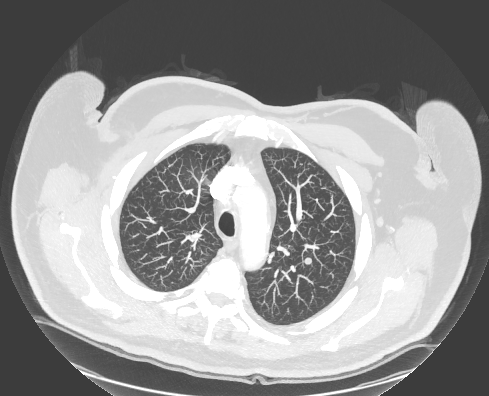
Thoracic CT, contrast-enhanced, 10 mm axial MIP, lung window settings.
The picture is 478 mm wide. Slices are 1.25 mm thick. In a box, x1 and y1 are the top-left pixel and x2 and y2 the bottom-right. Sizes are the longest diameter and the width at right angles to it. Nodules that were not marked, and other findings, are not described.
FINDINGS: Rounded solid nodule in the left upper zone, about 0.8 x 0.7 cm. Location on the image: x1=305 y1=258 x2=312 y2=264.
Conclusion: Upper zone of the left lung: solid nodule, 0.8 cm.